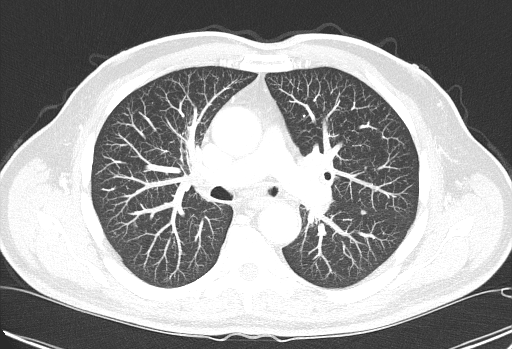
CT of the lungs, 11 mm axial MIP, lung window settings.
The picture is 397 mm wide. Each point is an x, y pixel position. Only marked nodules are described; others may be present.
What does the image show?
This projection shows a nodule of about 6 by 4 mm in the left lung.
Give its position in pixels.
Location on the image: (363, 212).